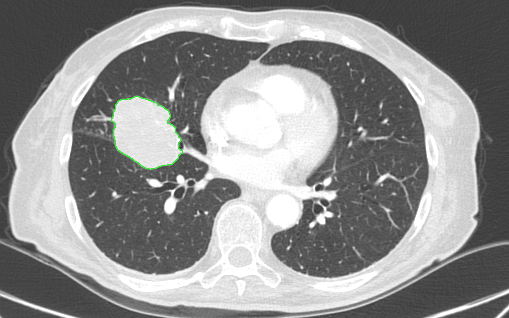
CT of the lungs, axial slice, lung window settings.
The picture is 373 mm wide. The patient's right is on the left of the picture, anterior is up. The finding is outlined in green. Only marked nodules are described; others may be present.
This slice shows a solid mass of about 60 x 46 mm in the right lung.